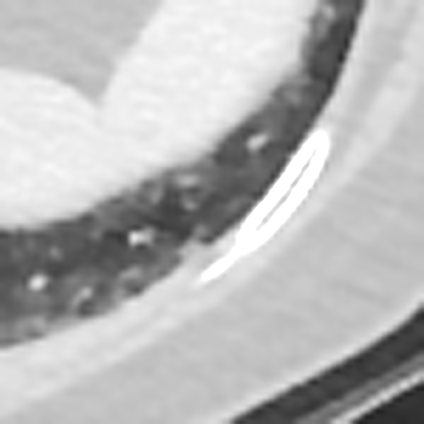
CT of the lungs, axial slice, magnified, lung window settings.
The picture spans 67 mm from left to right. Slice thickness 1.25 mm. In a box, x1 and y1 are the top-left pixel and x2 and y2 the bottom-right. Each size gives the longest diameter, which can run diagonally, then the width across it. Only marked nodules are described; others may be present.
Nodule in the lung, abutting the pleura, about 0.4 x 0.3 cm. Position: x1=176 y1=238 x2=202 y2=263.